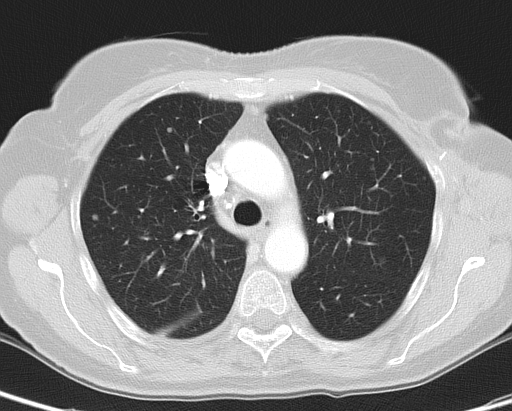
CT of the chest, contrast-enhanced, six axial slices from top to bottom, lung window.
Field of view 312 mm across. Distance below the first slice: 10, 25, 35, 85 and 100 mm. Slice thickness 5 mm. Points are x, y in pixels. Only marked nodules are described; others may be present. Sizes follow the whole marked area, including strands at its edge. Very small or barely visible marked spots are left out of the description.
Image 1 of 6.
There are two pulmonary nodules on this slice. (1) Lung nodule, 0.5 x 0.5 cm, in the upper zone of the right lung, subpleural, at (95, 217). (2) 0.4 x 0.3 cm lung nodule in the right upper lung, anteriorly, away from the chest wall, at (170, 130).
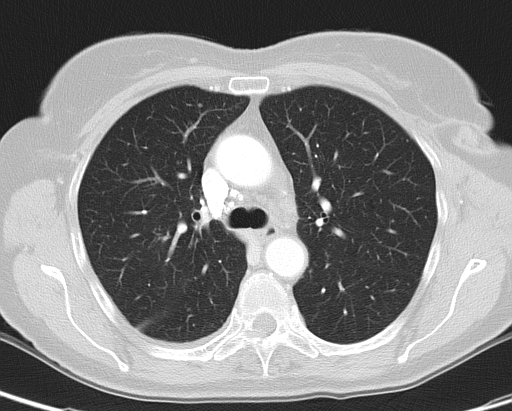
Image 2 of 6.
This slice shows a lung nodule of about 0.4 x 0.3 cm in the right lung, anterior, close to the pleura. It lies at (200, 104).
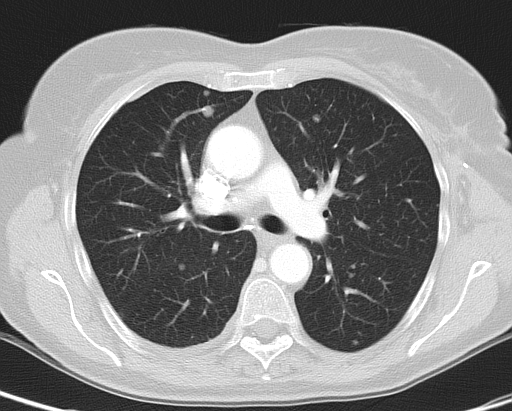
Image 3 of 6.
There are seven pulmonary nodules on this slice. (1) Lung nodule, 0.5 x 0.4 cm, in the right mid lung, surrounded by aerated lung, at (181, 266). (2) Lung nodule, 0.4 x 0.3 cm, in the right mid lung, anteriorly, against the mediastinum or hilum, at (206, 92). (3) 0.8 x 0.7 cm lung nodule in the right mid lung, anteriorly, at (208, 111). (4) Lung nodule, 0.6 x 0.6 cm, in the left mid zone, anteriorly, away from the chest wall, at (316, 118). (5) Lung nodule, 0.4 x 0.3 cm, in the left mid zone, surrounded by aerated lung, at (351, 275). (6) Lung nodule, 0.2 x 0.2 cm, in the left mid lung, away from the chest wall, at (353, 266). (7) 0.4 x 0.3 cm lung nodule in the left mid zone, posteriorly, at (355, 343).
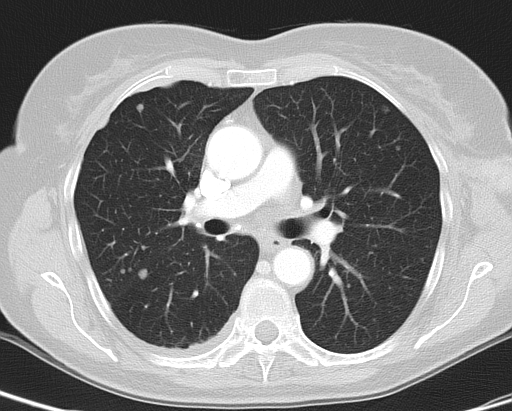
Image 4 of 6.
This slice shows at least six nodules. (1) Lung nodule, 0.3 x 0.2 cm, in the mid zone of the right lung, at (123, 270). (2) 0.4 x 0.3 cm lung nodule in the right mid lung, away from the chest wall, at (130, 270). (3) Lung nodule, 0.5 x 0.5 cm, in the mid zone of the right lung, anteriorly, close to the pleura, at (140, 107). (4) 0.7 x 0.6 cm lung nodule in the right mid zone, away from the chest wall, at (142, 274). (5) 2.8 x 0.7 cm elongated opacity in the right lung, anterior, at (164, 83). (6) 0.4 x 0.3 cm lung nodule in the left mid lung, anteriorly, at (398, 148).
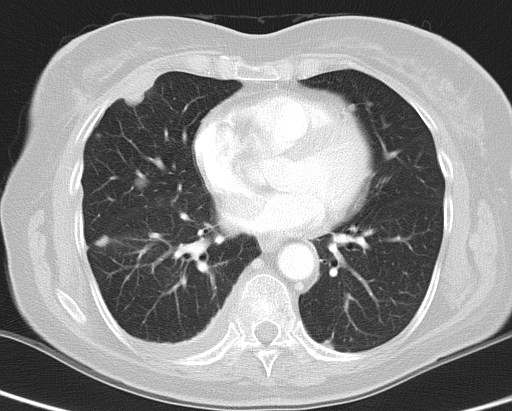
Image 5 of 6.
This slice shows at least seven lesions. (1) 0.5 x 0.4 cm lung nodule in the right lower zone, anteriorly, subpleural, at (100, 137). (2) Lung nodule, 1.1 x 0.7 cm, in the right lung, in contact with the chest wall pleura, at (103, 239). (3) 3.9 x 1.5 cm irregular mass or group of merging nodules in the right lung, anteriorly, at (133, 94). (4) Solid lung nodule, 1.0 x 0.8 cm, in the right lung, at (140, 181). (5) 0.9 x 0.6 cm lung nodule in the left lower zone, posteriorly, at (328, 343). (6) 0.5 x 0.4 cm lung nodule in the lower zone of the left lung, anteriorly, at (353, 108). (7) Lung nodule, 0.8 x 0.3 cm, in the left lower lung, anterior, at (369, 105).
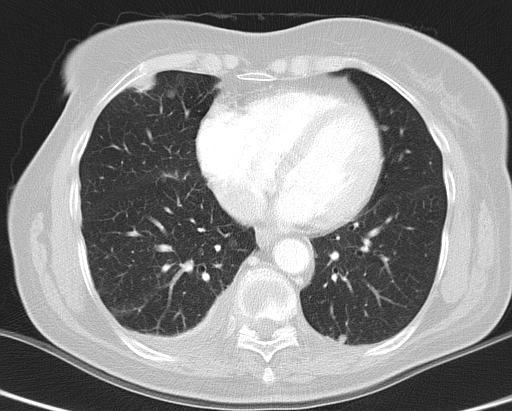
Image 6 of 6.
This slice shows at least four nodules. (1) Cluster of touching nodules or irregular nodule, 2.8 x 1.4 cm, in the right lung, anteriorly, at (154, 83). (2) Lung nodule, 0.5 x 0.4 cm, in the right basal lung, anteriorly, at (218, 86). (3) 0.6 x 0.5 cm lung nodule in the lower zone of the left lung, posterior, against the costal pleura, at (343, 339). (4) Lung nodule, 0.5 x 0.4 cm, in the left lower lung, anteriorly, at (384, 128).
Impression: These slices show multiple lesions in both lungs.